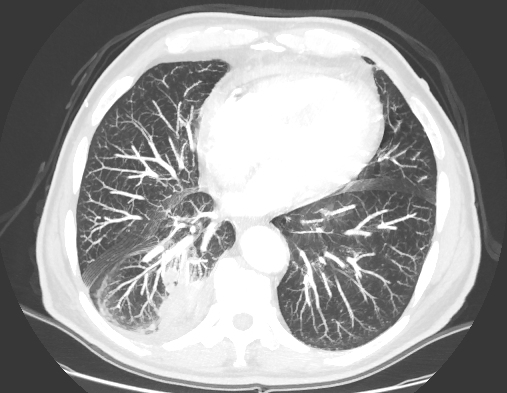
Thoracic CT, axial MIP over 11 mm, lung window settings.
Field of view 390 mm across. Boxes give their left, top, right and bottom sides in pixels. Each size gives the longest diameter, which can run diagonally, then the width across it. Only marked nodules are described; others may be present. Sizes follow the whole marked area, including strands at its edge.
- Findings: This projection shows an irregularly shaped solid mass of about 7.7 x 4.7 cm in the right lower lobe, posteriorly.
- Position: left=144, top=269, right=216, bottom=341.
- Impression: Solid mass in the right lower lobe, 7.7 cm.